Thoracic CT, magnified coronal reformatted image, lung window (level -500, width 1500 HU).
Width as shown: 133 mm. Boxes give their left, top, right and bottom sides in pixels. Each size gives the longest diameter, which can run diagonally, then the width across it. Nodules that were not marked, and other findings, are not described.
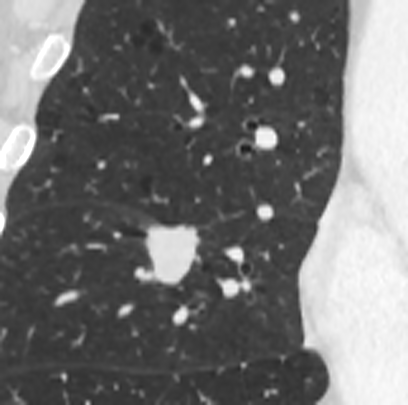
FINDINGS: This plane shows a solid nodule of about 23 by 20 mm in the lung. It lies within left=145, top=225, right=200, bottom=286.
Conclusion: Solid nodule in the lung, 23 mm.